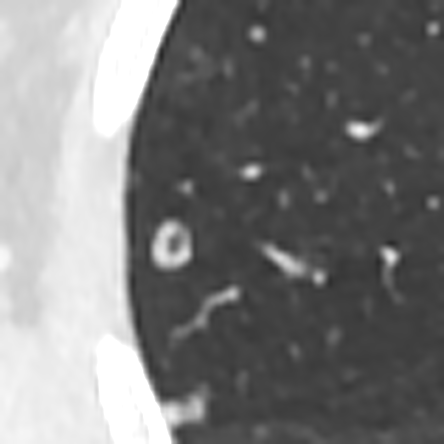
Chest CT, enlarged axial image, lung window settings.
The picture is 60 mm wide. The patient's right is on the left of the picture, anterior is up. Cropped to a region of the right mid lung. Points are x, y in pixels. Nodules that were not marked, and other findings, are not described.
On this image: There are two pulmonary nodules on this slice. (1) 0.8 x 0.7 cm lesion in the mid zone of the right lung, close to the pleura, at (174, 248). (2) Pulmonary nodule, 0.7 x 0.5 cm, in the right lung, abutting the pleura, at (189, 410).
Summary: Multiple pulmonary nodules, up to 0.8 cm here.